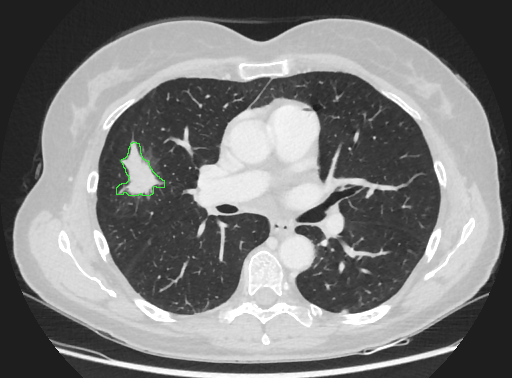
Chest CT, contrast-enhanced, transverse slice, lung window settings.
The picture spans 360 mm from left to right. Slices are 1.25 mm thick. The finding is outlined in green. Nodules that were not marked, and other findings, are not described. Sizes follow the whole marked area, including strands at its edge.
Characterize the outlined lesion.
There is an irregularly shaped solid mass in the right mid lung, measuring about 3.8 x 3.4 cm.